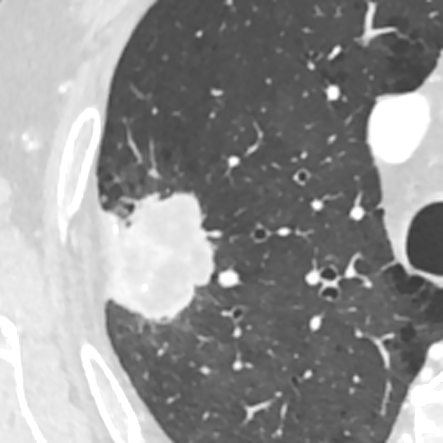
Chest CT, targeted transverse slice, lung window.
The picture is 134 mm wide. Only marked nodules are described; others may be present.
On this image: This slice shows a solid mass of about 42 x 39 mm in the lung, against the costal pleura. It is of uniform soft-tissue density and hides the vessels within it.